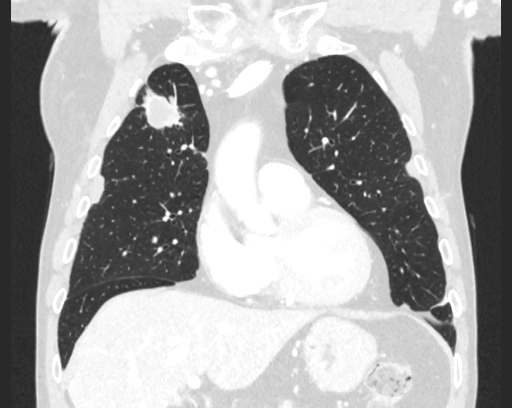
Thoracic CT, contrast-enhanced, coronal reformatted image, lung window.
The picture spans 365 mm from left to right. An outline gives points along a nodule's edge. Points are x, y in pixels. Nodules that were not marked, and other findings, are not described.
This plane shows a solid mass of about 29 x 23 mm in the right upper lobe. Its outline runs through 148,95 145,99 147,101 145,105 150,124 155,127 161,127 177,122 179,115 176,105 169,104 163,97 157,97 153,94.